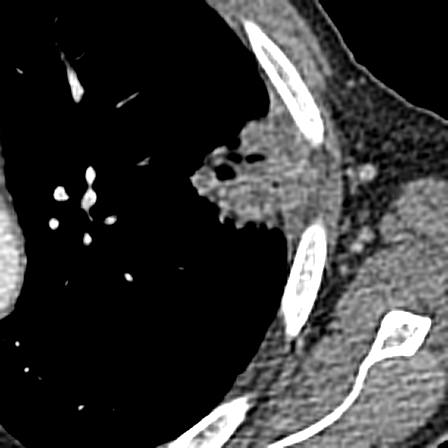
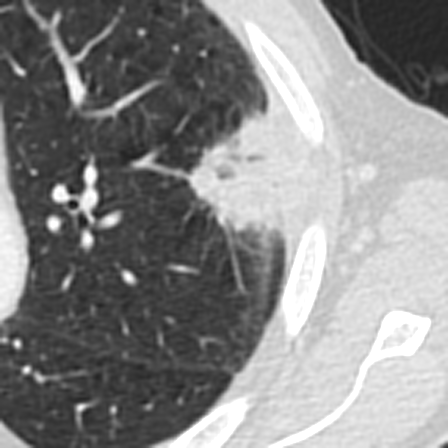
CT of the chest, enlarged transverse slice, shown in a soft-tissue window and a lung window.
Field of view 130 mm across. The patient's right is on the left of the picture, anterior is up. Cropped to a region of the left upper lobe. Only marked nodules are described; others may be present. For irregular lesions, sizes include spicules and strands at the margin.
This slice shows an irregular solid lung mass of about 5.8 x 4.0 cm in the left upper lobe, abutting the pleura. It is of uniform soft-tissue density and hides the vessels within it. On the soft-tissue window it remains visible, about 30 HU.